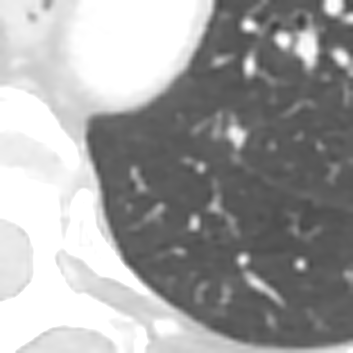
Chest CT, enlarged axial slice, lung window settings.
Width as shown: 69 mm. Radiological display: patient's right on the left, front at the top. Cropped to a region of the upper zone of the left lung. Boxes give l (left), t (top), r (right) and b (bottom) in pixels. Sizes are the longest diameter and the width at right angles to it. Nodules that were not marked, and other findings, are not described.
- Findings: There is a nodule in the upper zone of the left lung, away from the chest wall, measuring about 5 mm.
- Position: It lies within l=231, t=127, r=248, b=153.